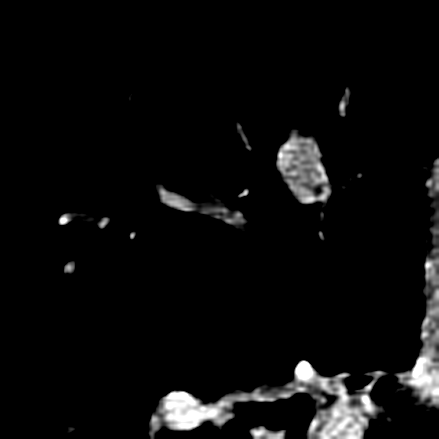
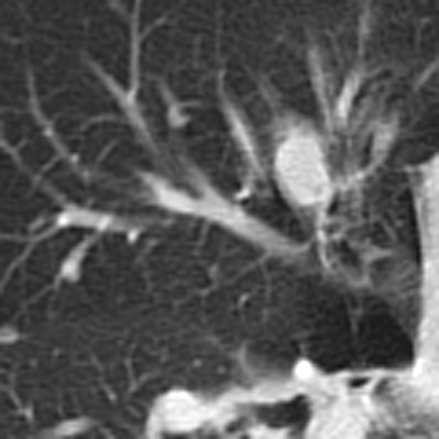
Chest CT, enlarged axial slice, mediastinal window, then lung window.
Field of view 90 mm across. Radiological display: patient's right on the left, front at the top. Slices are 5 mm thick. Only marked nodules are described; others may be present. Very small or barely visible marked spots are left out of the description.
There is an oval solid nodule in the lung, away from the chest wall, measuring about 1.4 x 1.0 cm. It is of uniform soft-tissue density and hides the vessels within it.